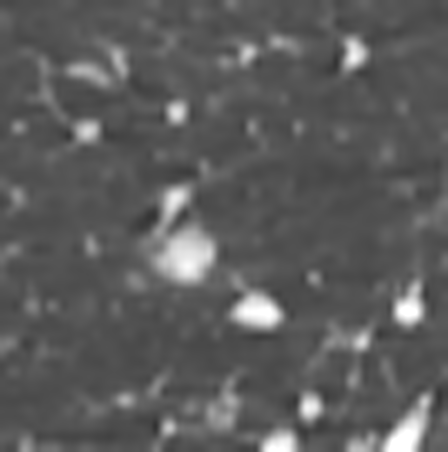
Thoracic CT, magnified coronal reformatted image, lung window settings.
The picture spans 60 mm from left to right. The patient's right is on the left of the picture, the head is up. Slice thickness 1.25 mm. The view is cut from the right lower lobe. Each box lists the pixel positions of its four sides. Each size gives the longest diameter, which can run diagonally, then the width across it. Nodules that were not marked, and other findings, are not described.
Description: Solid pulmonary nodule in the right lower lobe, about 0.8 x 0.7 cm. Location on the image: left=161, top=235, right=219, bottom=281.